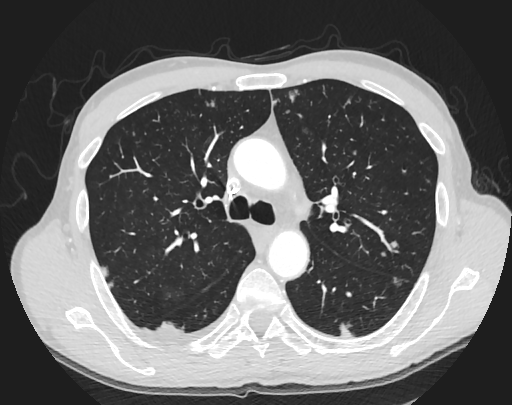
Thoracic CT, whole-chest slice followed by magnified views.
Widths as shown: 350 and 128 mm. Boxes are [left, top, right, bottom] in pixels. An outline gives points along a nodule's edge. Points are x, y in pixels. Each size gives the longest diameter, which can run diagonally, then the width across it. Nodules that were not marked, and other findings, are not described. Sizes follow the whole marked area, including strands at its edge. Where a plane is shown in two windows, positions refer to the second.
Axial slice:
This slice shows at least ten lesions. (1) 1.9 x 0.6 cm band-like opacity in the right lung, posteriorly, abutting the pleura, outline 100,266 102,274 110,291 113,288 113,282 112,281 108,283 105,279 109,275 107,266. (2) Irregular mass or group of merging nodules, 3.1 x 1.2 cm, in the right lung, posterior, in contact with the chest wall pleura, within [141, 321, 186, 337]. (3) Nodule, 0.8 x 0.6 cm, in the right lung, anterior, subpleural, within [205, 100, 215, 107]. (4) 0.5 x 0.4 cm cluster of touching nodules or irregular nodule, anteriorly, within [273, 99, 280, 105]. (5) Nodule, 0.4 x 0.2 cm, in the left lung, anterior, surrounded by aerated lung, at (288, 111). (6) 1.0 x 0.8 cm cluster of touching nodules or irregular nodule in the left lung, anterior, subpleural, within [289, 89, 300, 102]. (7) 1.3 x 1.2 cm cluster of touching nodules or irregular nodule in the left lung, posterior, within [339, 322, 353, 337]. (8) 0.3 x 0.3 cm nodule in the left lung, anterior, away from the chest wall, at (355, 153). (9) Nodule, 0.4 x 0.3 cm, in the left lung, surrounded by aerated lung, at (385, 254). (10) 0.6 x 0.5 cm nodule in the left lung, away from the chest wall, within [390, 240, 398, 248].
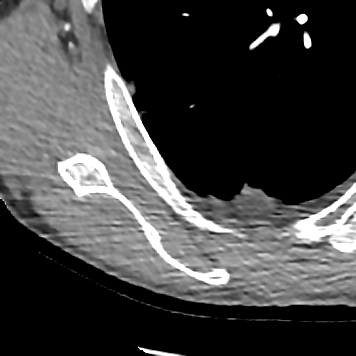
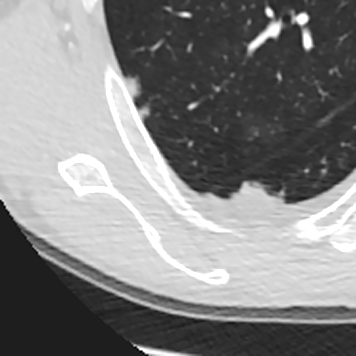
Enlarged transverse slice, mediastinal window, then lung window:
At least two lesions are seen on this slice. (1) Band-like opacity, 1.9 x 0.6 cm, abutting the pleura, outline 125,76 128,92 143,124 149,119 149,107 147,105 139,108 134,101 142,93 140,81 137,76. (2) Group of merging nodules or irregular mass, 3.1 x 1.2 cm, in contact with the chest wall pleura, within [203, 181, 288, 212].
Summary: These slices show multiple lesions in both lungs.